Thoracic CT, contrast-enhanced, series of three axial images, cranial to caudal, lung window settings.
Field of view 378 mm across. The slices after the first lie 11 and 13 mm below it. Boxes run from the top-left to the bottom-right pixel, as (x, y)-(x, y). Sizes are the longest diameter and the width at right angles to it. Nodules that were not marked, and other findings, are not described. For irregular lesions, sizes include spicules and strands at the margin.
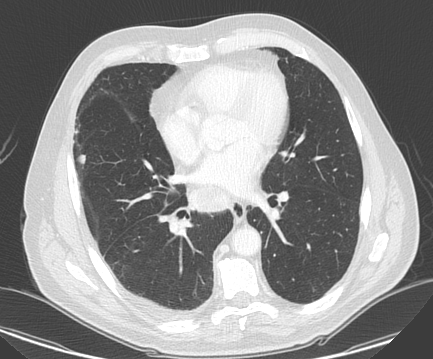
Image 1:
Solid nodule in the right lung, subpleural, about 8 mm. Distance to the pleura is about 4 mm. Location on the image: (78, 154)-(85, 163).
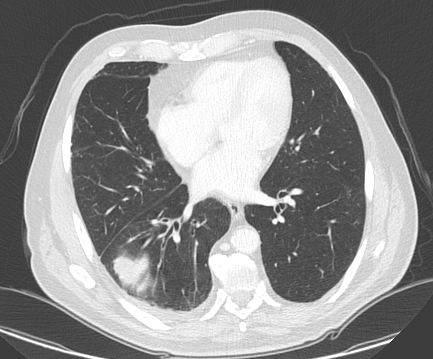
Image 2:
This slice shows a solid mass of about 29 x 23 mm in the right lower lung, posteriorly. It lies within (114, 257)-(146, 282).
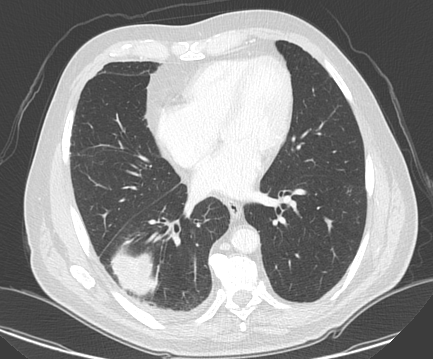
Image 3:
This slice shows an irregularly shaped solid mass of about 44 x 34 mm in the right lower zone, posteriorly. It is of uniform soft-tissue density and hides the vessels within it. It lies within (112, 255)-(156, 293).
Conclusion: Two lesions are seen on these slices in the right lung.